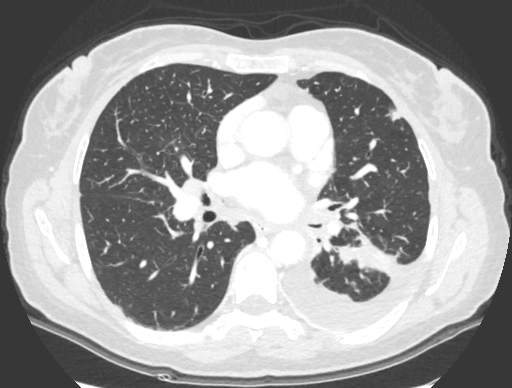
CT of the chest, axial slice, lung window (level -600, width 1500 HU).
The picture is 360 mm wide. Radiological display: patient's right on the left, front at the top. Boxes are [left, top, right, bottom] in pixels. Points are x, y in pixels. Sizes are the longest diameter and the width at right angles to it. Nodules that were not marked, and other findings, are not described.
There are two pulmonary nodules on this slice. (1) Pulmonary nodule, 5 mm, in the left lung, posterior, peripheral, at (353, 284). (2) Solid pulmonary nodule, 7 mm, in the left lung, anteriorly, within [392, 113, 401, 121].